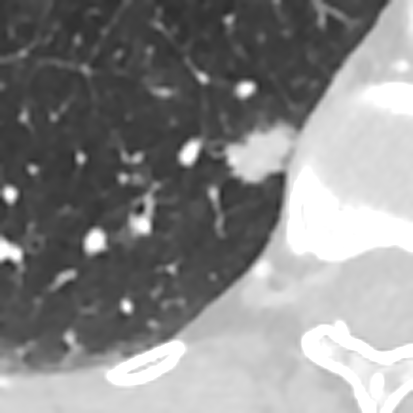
Chest CT, enlarged axial slice, lung window.
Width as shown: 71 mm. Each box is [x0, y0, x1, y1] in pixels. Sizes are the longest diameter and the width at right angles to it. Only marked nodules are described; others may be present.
This slice shows a solid nodule of about 13 x 10 mm in the lung. It is of uniform soft-tissue density and hides the vessels within it. Location on the image: [227, 121, 297, 185].